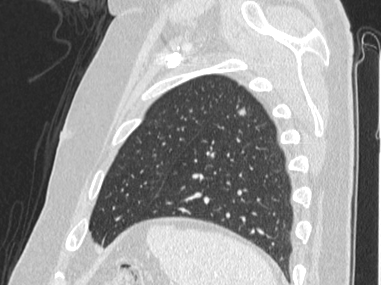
Thoracic CT, sagittal reconstruction, lung window settings.
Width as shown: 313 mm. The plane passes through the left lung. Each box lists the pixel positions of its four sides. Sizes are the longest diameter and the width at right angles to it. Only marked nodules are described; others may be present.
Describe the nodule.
There is a solid pulmonary nodule in the left lung, measuring about 7 by 5 mm.
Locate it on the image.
Location on the image: left=239, top=110, right=247, bottom=115.